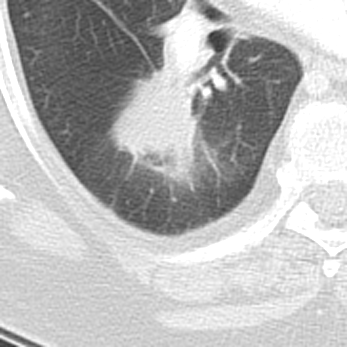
Chest CT, three enlarged axial slices from top to bottom, lung window (level -600, width 1600 HU).
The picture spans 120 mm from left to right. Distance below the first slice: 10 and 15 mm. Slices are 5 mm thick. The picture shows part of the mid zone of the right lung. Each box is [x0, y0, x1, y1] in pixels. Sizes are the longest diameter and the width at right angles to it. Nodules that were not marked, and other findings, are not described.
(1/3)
Solid mass in the right mid zone, against the mediastinum or hilum, about 36 by 31 mm. It is of uniform soft-tissue density and hides the vessels within it. It lies within [111, 67, 199, 169].
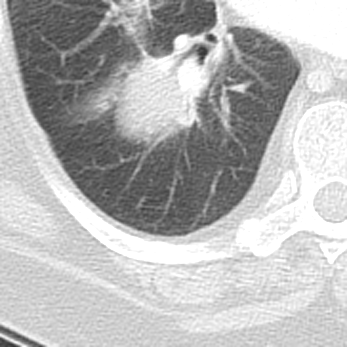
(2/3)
A solid mass is seen in the right mid lung; it measures about 29 by 24 mm on this slice. It lies within [114, 67, 188, 136].
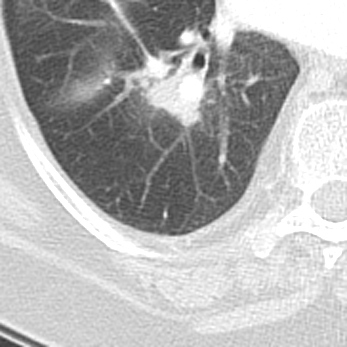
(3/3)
This slice shows a solid mass of about 22 by 21 mm in the mid zone of the right lung. Location on the image: [147, 67, 205, 125].
Impression: Solid mass in the right mid lung, up to 36 mm on these images.